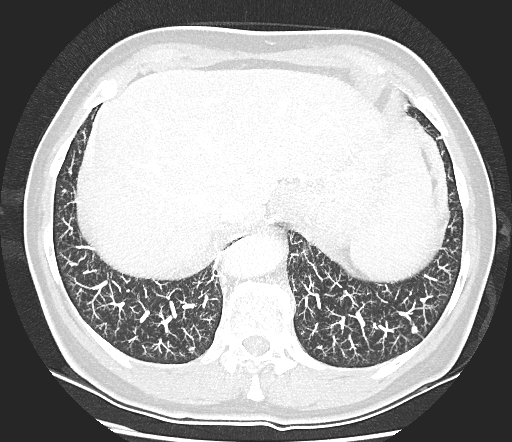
Thoracic CT, contrast-enhanced, axial MIP over 9 mm, lung window (level -500, width 1500 HU).
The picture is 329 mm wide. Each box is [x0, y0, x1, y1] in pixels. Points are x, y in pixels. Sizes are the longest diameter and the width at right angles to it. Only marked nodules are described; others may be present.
FINDINGS: This projection shows two pulmonary nodules. (1) 4 mm nodule in the right basal lung, posterior, at (192, 348). (2) 6 mm solid nodule in the left basal lung, posterior, within [411, 325, 418, 333].
IMPRESSION: Multiple pulmonary nodules in both lungs, up to 6 mm here.